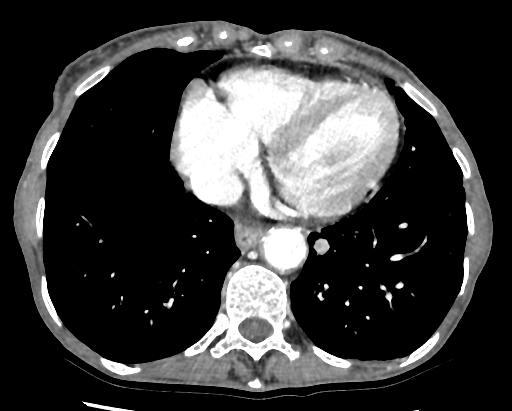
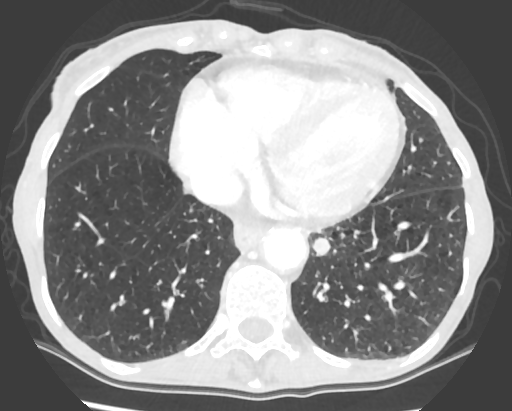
Chest CT with intravenous contrast, axial image, shown in a soft-tissue window and a lung window.
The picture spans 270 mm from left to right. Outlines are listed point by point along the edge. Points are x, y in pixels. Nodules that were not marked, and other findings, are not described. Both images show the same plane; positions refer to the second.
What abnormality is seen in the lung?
A rounded solid nodule is seen in the left lower lobe; it measures about 9 mm on this slice.
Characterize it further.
It is dense throughout, with no ground-glass part.
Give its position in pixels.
Its edge follows 324,239 316,242 313,247 321,254 327,252 329,249 329,244.